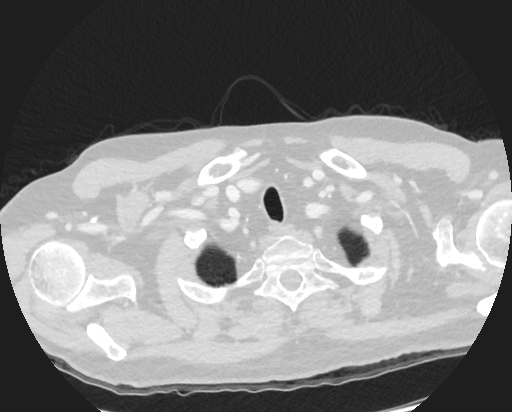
Thoracic CT, six axial slices from top to bottom, lung window settings.
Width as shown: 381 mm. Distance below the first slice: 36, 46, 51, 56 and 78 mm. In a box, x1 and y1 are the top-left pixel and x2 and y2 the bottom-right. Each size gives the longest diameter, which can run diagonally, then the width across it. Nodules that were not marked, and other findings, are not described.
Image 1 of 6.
No nodule is recorded at this level.
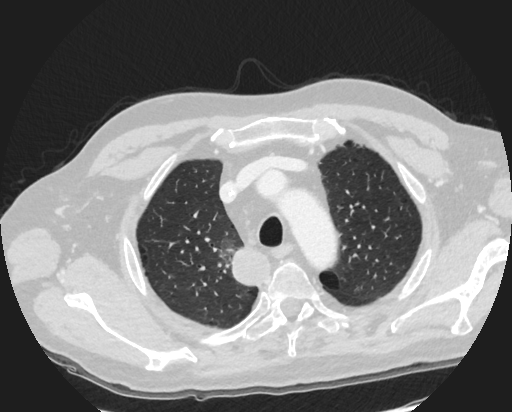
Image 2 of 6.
Rounded solid mass in the right upper lobe, abutting the mediastinal or hilar structures, about 31 by 27 mm. It lies within x1=233 y1=249 x2=270 y2=285.
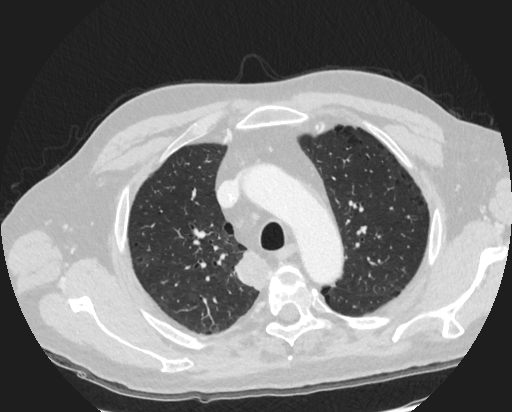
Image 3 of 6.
At this level it is about 31 by 25 mm. It is of uniform soft-tissue density and hides the vessels within it. Its bounding box is x1=235 y1=250 x2=269 y2=290.
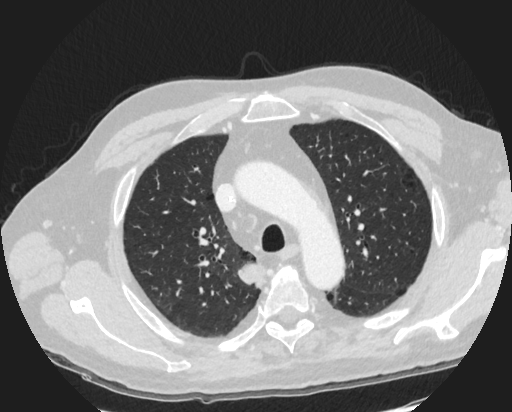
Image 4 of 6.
It measures about 22 by 16 mm on this slice. It is larger on the slices above. It lies within x1=239 y1=265 x2=266 y2=288.
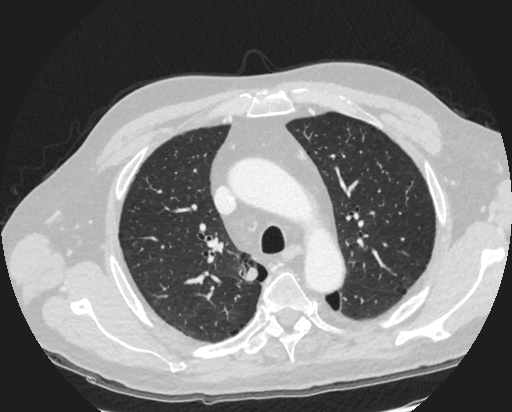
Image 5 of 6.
At this level it is about 10 by 7 mm. This slice passes near its lower edge. It lies within x1=246 y1=269 x2=257 y2=280.
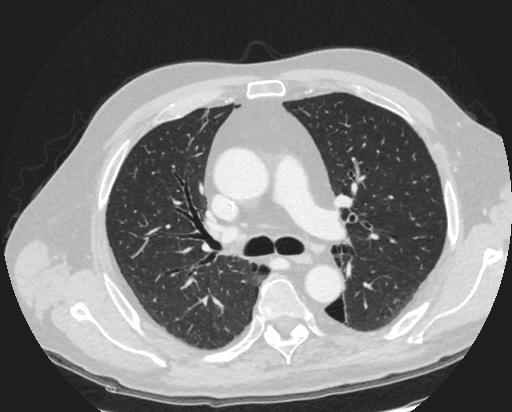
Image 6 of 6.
No nodule is recorded at this level.
Conclusion: Solid mass in the right upper lobe. It has a volume of about 17 mL and a craniocaudal extent of 42 mm.